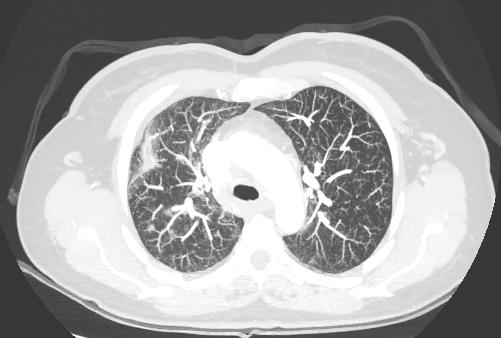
CT of the lungs, contrast-enhanced, 11 mm axial MIP, lung window (level -600, width 1500 HU).
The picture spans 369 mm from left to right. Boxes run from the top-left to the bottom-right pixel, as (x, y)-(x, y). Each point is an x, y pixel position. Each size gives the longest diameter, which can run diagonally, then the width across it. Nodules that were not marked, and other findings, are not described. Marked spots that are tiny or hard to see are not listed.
This projection shows at least two nodules. (1) Solid lesion, 16 by 10 mm, in the right upper lobe, within (142, 155)-(157, 174). (2) Nodule, 5 mm, in the right upper zone, posteriorly, at (151, 228).